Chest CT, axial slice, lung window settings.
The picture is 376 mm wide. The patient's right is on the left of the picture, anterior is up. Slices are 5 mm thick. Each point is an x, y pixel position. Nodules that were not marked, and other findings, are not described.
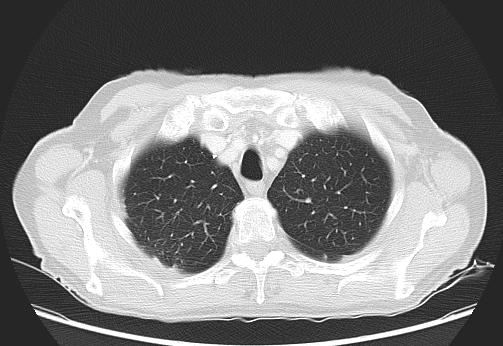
Three nodules are seen on this slice. (1) 7 by 4 mm pulmonary nodule in the upper zone of the right lung, posteriorly, at (156, 258). (2) 5 mm pulmonary nodule in the right upper zone, posteriorly, at (175, 267). (3) Pulmonary nodule, 4 mm, in the left apical lung, posterior, against the costal pleura, at (324, 255).